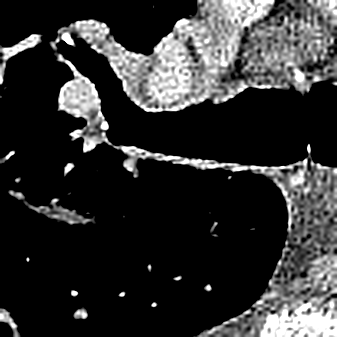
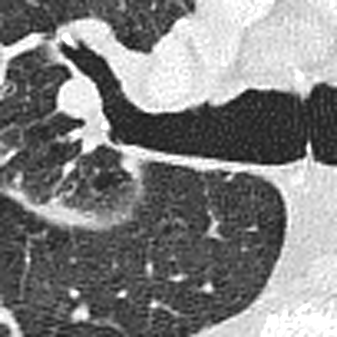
Chest CT, axial slice, magnified, mediastinal window, then lung window.
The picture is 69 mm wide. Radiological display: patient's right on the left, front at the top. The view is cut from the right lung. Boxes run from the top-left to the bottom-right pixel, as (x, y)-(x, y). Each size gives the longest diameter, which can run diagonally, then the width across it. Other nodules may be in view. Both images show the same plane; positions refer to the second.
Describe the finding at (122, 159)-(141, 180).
Lung nodule in the right lung, away from the chest wall, about 5 mm.